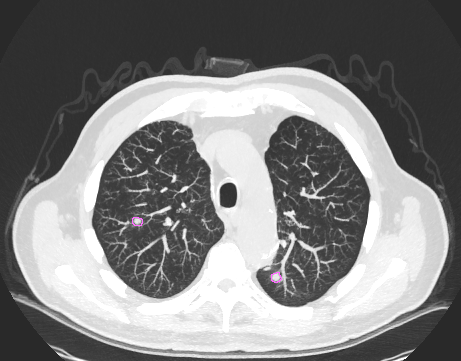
CT of the chest, 10 mm axial MIP, lung window.
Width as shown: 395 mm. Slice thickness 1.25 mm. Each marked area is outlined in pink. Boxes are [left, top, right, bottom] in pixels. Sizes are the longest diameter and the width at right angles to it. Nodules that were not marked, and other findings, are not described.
There are two pulmonary nodules on this projection. (1) Solid lung nodule, 8 x 6 mm, in the upper zone of the right lung, within [133, 218, 141, 224]. (2) Solid lung nodule, 7 mm, in the left lung, posterior, within [272, 273, 280, 281].